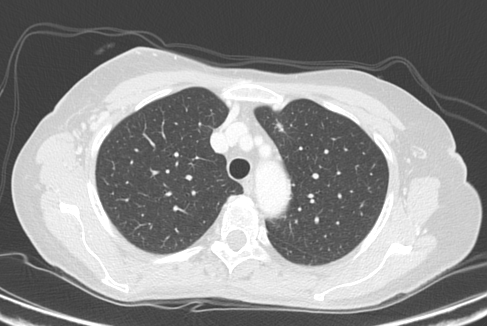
CT of the lungs, contrast-enhanced, series of six axial images, cranial to caudal, lung window.
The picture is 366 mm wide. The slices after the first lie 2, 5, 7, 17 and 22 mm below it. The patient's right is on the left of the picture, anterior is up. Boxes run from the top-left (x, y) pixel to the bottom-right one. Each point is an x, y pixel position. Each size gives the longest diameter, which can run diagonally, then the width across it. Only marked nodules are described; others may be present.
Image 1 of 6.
Lesion in the left upper zone, anteriorly, about 1.0 x 0.5 cm. It is larger on the slices above. Position: (277, 122) to (284, 132).
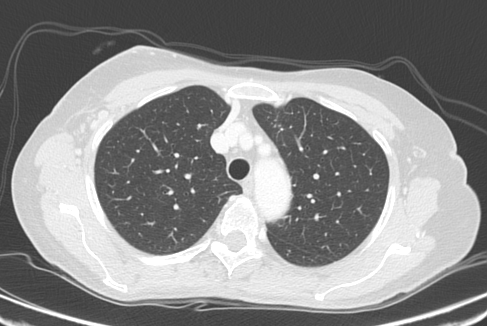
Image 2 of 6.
A lesion is seen in the left upper lung, anterior; it measures about 0.4 x 0.3 cm on this slice. This slice passes near its lower edge. Position: (280, 125).
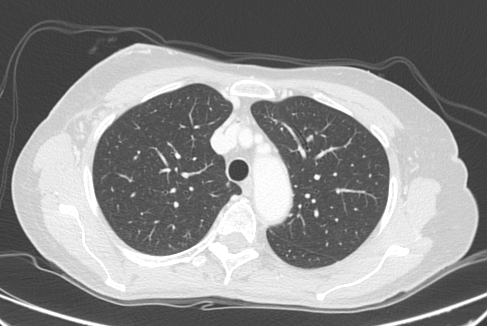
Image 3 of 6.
Ovoid nodule in the left upper zone, anterior, surrounded by aerated lung, about 0.8 x 0.5 cm. Location on the image: (306, 134) to (314, 143).
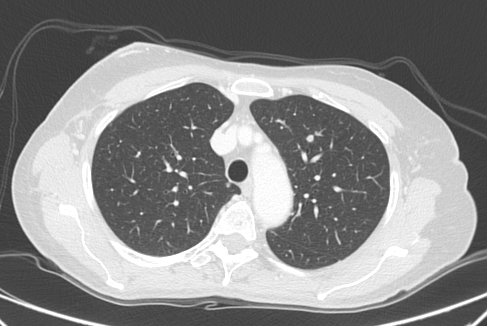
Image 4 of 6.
A round nodule is seen in the left upper lung, anteriorly, surrounded by aerated lung; it measures about 0.7 x 0.6 cm on this slice. Its bounding box is (305, 134) to (313, 143).
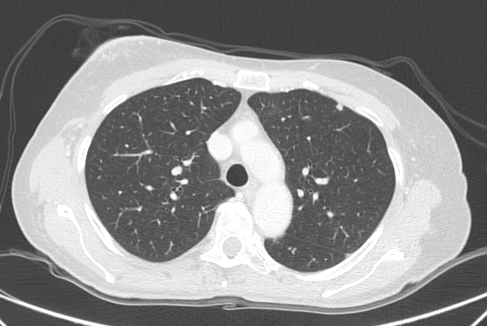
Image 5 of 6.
There is a nodule in the left upper lung, anteriorly, in contact with the chest wall pleura, measuring about 0.6 x 0.4 cm. Location on the image: (336, 104) to (343, 110).
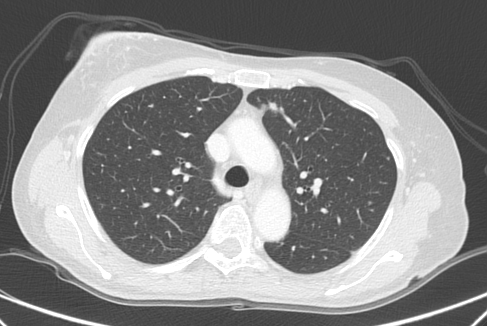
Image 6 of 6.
Oval nodule in the left upper lung, anteriorly, about 1.1 x 0.6 cm. Location on the image: (268, 102) to (278, 112).
Impression: These slices show multiple nodules in the left lung.